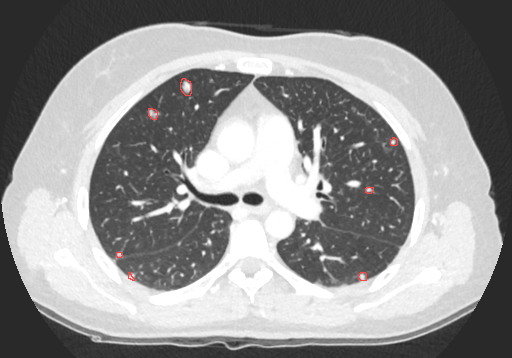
CT of the chest with intravenous contrast, axial slice, lung window (level -550, width 1400 HU).
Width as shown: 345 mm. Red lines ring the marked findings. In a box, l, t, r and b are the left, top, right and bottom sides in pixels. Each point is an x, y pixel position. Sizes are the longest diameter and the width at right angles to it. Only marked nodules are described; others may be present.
FINDINGS: At least seven nodules are seen on this slice. (1) 3 mm nodule in the right lung, posterior, peripheral, at (118, 254). (2) Irregular nodule or cluster of touching nodules, 5 x 2 mm, in the right lung, posterior, at (129, 273). (3) Nodule, 7 x 5 mm, in the right lung, anterior, within l=149, t=109, r=156, b=118. (4) 11 x 7 mm solid nodule in the right lung, anterior, peripheral, within l=181, t=79, r=190, b=94. (5) 5 mm nodule in the left lung, posterior, within l=359, t=273, r=365, b=279. (6) 5 mm nodule in the left lung, surrounded by aerated lung, within l=366, t=188, r=372, b=192. (7) 4 mm nodule in the left lung, abutting the pleura, at (394, 141).
IMPRESSION: Multiple pulmonary nodules in both lungs, up to 11 mm here.